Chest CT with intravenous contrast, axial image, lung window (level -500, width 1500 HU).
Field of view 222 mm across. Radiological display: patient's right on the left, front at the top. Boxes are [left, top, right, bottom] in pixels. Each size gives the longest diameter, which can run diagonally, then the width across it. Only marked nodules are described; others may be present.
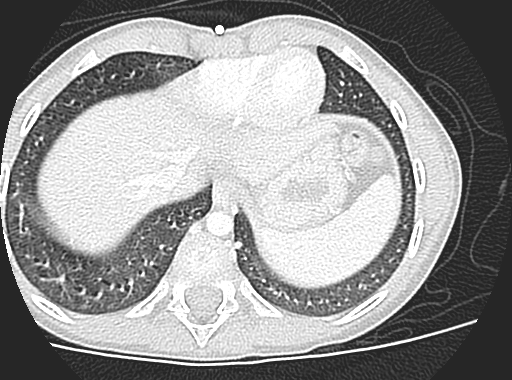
- Findings: There is a lung nodule in the lung, posterior, measuring about 4 mm.
- Position: [234, 242, 242, 249].
- Impression: Lung nodule in the lung, mean diameter 4 mm.